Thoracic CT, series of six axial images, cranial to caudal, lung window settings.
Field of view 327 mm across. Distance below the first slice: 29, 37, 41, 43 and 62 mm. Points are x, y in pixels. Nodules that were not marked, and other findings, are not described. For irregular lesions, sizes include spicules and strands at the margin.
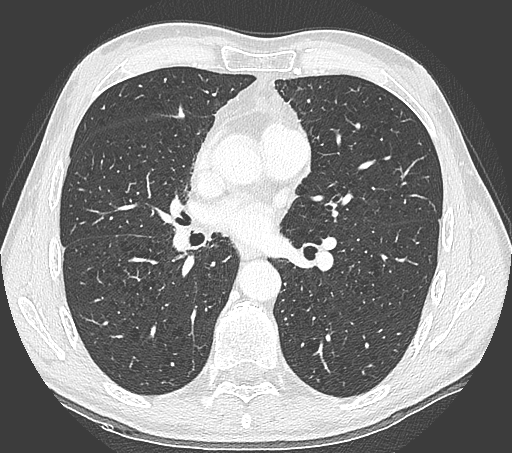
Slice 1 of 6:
No nodule is recorded at this level.
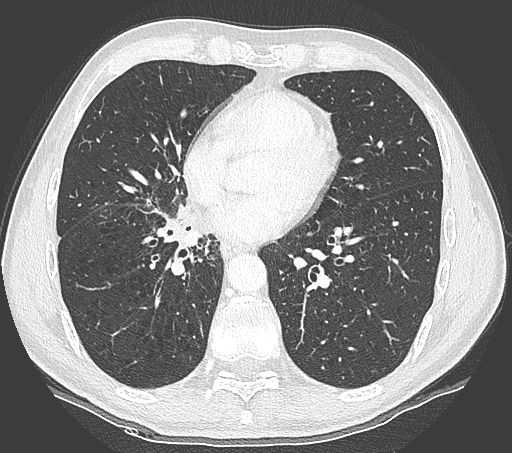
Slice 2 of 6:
This slice shows a solid mass of about 31 by 29 mm in the right lung. Location on the image: (193, 222).
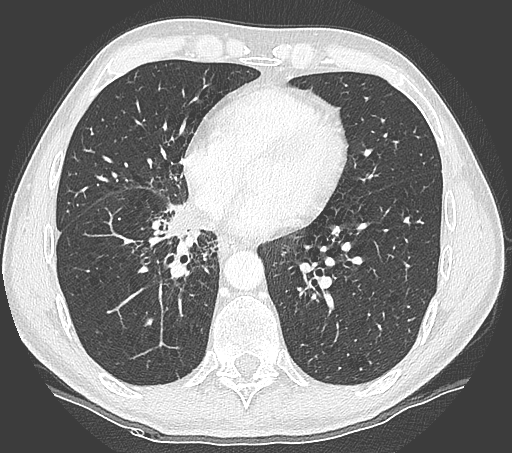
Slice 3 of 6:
The mass measures about 30 by 22 mm here. Location on the image: (188, 220).
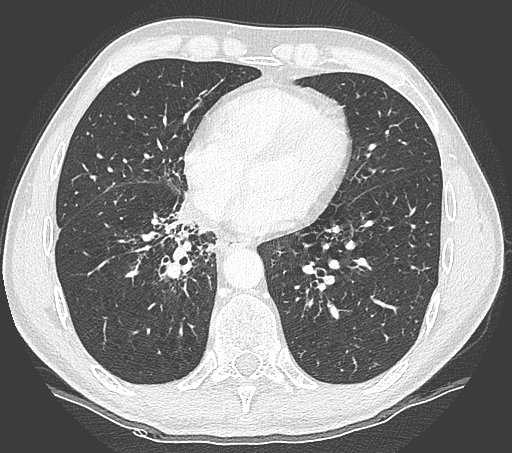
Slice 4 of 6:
The mass measures about 30 by 19 mm here. Location on the image: (189, 215).
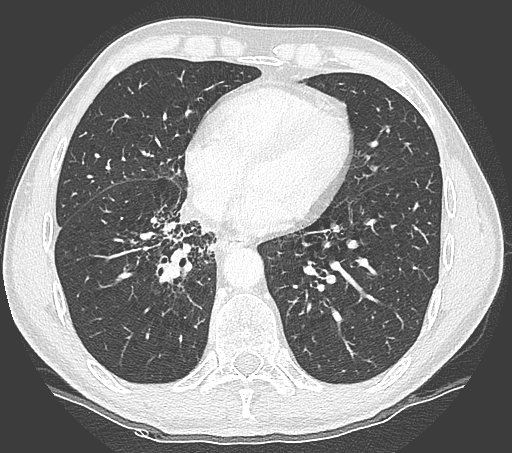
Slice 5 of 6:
About 32 by 18 mm here. Location on the image: (190, 213).
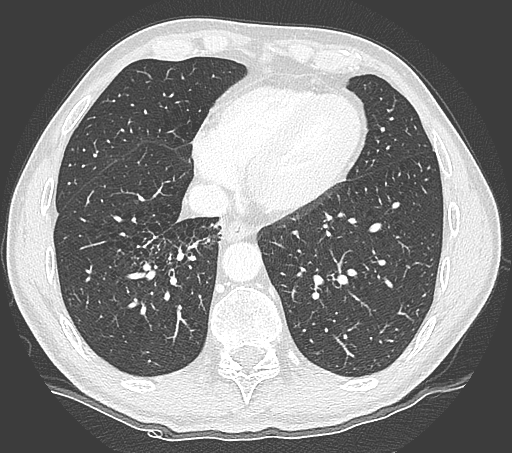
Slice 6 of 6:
No nodule is recorded at this level.
Impression: Solid mass in the right lung, up to 32 mm on these images. A lung mass over 3 cm is treated as cancer until proven otherwise and usually needs PET/CT and tissue sampling.